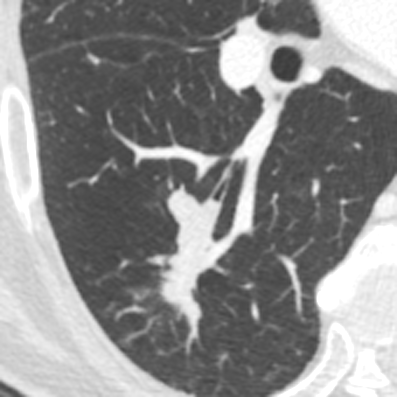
Chest CT, transverse slice, magnified, lung window settings.
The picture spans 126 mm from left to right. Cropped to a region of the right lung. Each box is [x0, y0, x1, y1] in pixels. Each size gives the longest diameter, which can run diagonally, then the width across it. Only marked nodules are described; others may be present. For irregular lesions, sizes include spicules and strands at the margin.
- Findings: This slice shows a solid lung mass of about 46 x 22 mm in the right lung.
- Position: It lies within [159, 185, 221, 330].